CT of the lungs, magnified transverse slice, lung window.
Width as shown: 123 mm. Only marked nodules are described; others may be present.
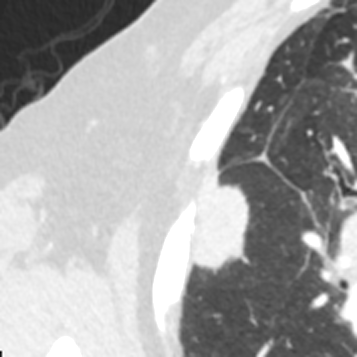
A solid mass is seen in the lung, in contact with the chest wall pleura; it measures about 38 by 20 mm on this slice. It is dense throughout, with no ground-glass part.